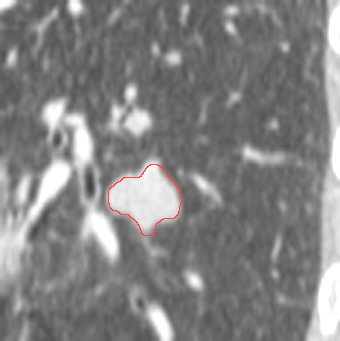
CT of the chest, targeted sagittal reconstruction, lung window settings.
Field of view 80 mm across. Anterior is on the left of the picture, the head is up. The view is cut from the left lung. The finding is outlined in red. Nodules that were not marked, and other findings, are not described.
There is a solid lung nodule in the left lung, measuring about 17 x 16 mm. It is dense throughout, with no ground-glass part.